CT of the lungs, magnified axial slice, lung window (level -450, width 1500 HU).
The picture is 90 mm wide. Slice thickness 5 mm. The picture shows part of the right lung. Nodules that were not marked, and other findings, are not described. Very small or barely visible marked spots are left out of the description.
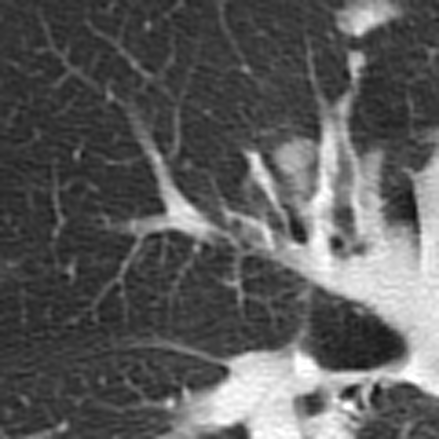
On this image: An oval solid nodule is seen in the right lung, away from the chest wall; it measures about 13 x 8 mm on this slice.